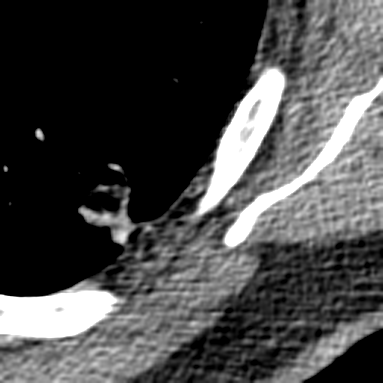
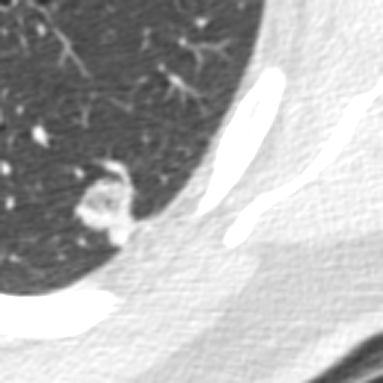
CT of the chest, several views of one nodule.
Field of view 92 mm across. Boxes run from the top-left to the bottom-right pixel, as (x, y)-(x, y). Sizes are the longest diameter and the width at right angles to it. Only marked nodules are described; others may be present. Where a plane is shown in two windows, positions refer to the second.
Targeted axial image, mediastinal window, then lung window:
There is a solid nodule in the lung, abutting the pleura, measuring about 1.7 x 1.6 cm. It is of uniform soft-tissue density and hides the vessels within it. It lies within (74, 180)-(139, 246).
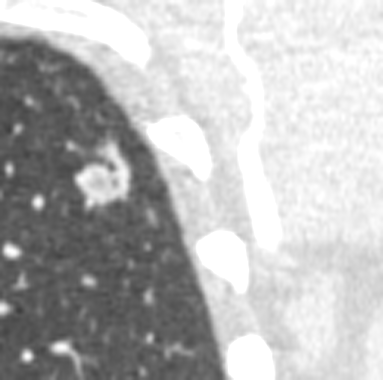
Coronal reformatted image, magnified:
At this level it is about 1.5 x 1.3 cm. It lies within (75, 150)-(134, 204).
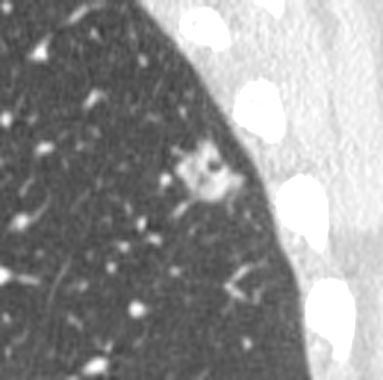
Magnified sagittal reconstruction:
About 1.7 x 1.2 cm here. Position: (179, 150)-(244, 204).
Summary: Solid nodule in the lung. It has a volume of about 1.4 mL and a craniocaudal extent of 13 mm.